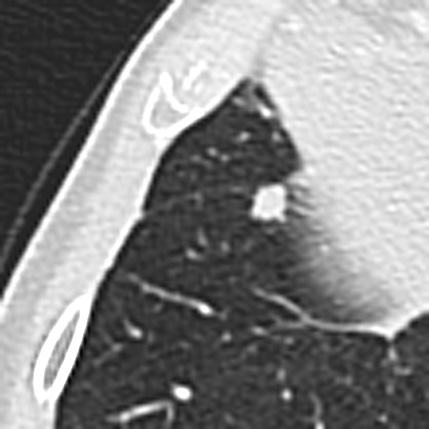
CT of the lungs, magnified transverse slice, lung window.
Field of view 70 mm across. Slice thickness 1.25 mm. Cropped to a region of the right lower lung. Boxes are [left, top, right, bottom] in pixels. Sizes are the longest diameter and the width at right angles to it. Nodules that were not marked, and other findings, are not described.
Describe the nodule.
A solid nodule is seen in the right lower lung; it measures about 6 mm on this slice.
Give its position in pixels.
It lies within [257, 187, 284, 217].